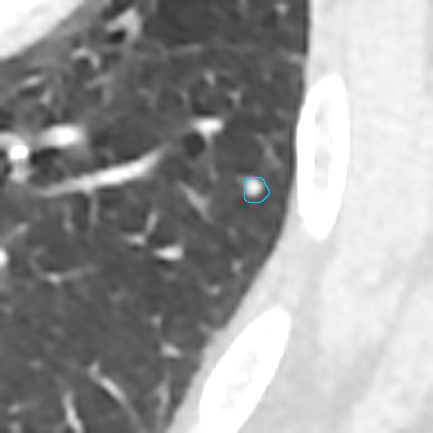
CT of the lungs, transverse slice, magnified, lung window settings.
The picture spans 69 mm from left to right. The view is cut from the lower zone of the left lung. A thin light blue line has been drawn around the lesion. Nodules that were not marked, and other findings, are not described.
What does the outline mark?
Pulmonary nodule in the left lower lung, about 4 mm.